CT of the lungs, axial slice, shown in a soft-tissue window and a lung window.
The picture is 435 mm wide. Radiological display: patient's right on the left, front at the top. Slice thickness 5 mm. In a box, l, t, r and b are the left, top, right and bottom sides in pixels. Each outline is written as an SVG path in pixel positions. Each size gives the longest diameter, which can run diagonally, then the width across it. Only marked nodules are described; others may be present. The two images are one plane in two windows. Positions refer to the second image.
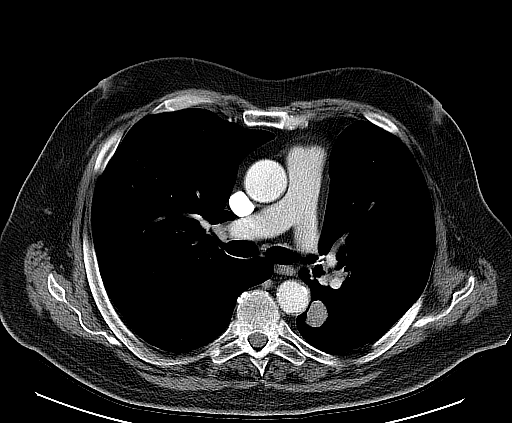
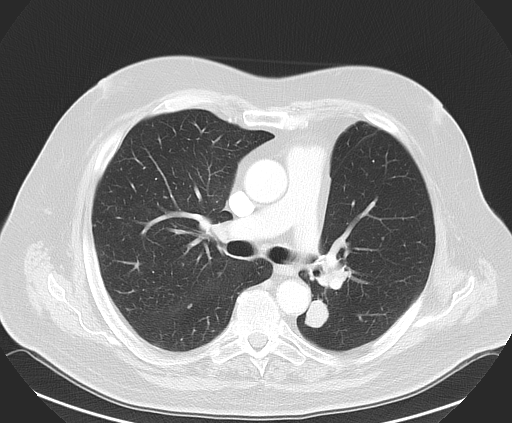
Two nodules are seen on this slice. (1) 0.6 x 0.4 cm nodule in the right mid lung, posteriorly, surrounded by aerated lung, within l=187, t=304, r=193, b=309. (2) Solid nodule, 2.6 x 2.1 cm, in the left mid zone, posteriorly, outline M323 302L315 301L309 304L307 308V314L305 318L304 325L315 327L322 326L328 317L327 308Z.